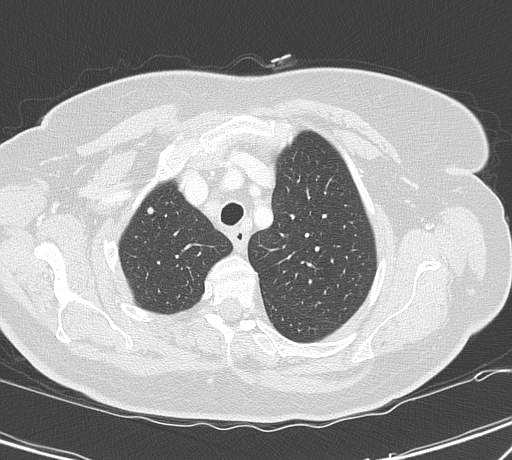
CT of the lungs, axial slice, lung window.
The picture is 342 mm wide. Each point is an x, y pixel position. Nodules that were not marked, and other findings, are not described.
Description: There is a pulmonary nodule in the right upper lung, anteriorly, close to the pleura, measuring about 0.5 x 0.4 cm. Location on the image: (151, 211).
Summary: Pulmonary nodule in the right upper lung, 0.5 cm in average diameter.